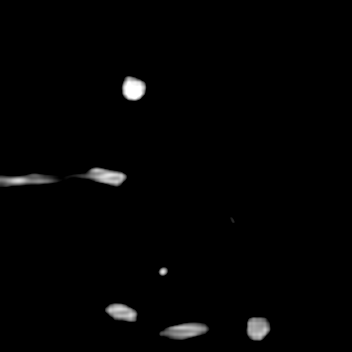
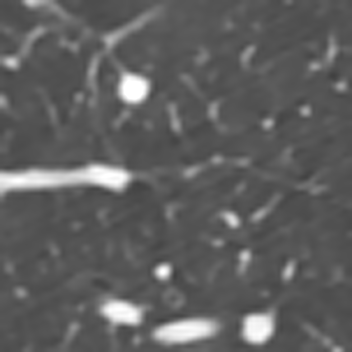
Thoracic CT, one nodule in several planes.
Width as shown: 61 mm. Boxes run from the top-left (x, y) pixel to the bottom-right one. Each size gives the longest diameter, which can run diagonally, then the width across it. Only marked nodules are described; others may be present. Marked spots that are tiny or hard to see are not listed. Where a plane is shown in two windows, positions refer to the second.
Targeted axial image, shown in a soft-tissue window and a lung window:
A solid nodule is seen in the lung, surrounded by aerated lung; it measures about 6 mm on this slice. Position: (116, 74) to (152, 106).
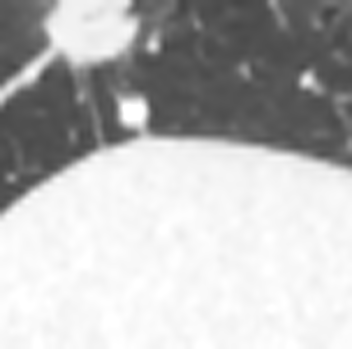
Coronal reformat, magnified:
Solid nodule in the lung, about 7 mm. Location on the image: (117, 95) to (151, 130).
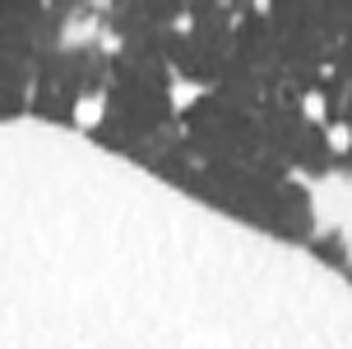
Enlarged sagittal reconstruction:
Solid nodule in the lung, about 7 x 5 mm. Position: (74, 95) to (107, 130).
Summary: Solid nodule in the lung. It has a volume of about 130 mm³ and a craniocaudal extent of 6 mm.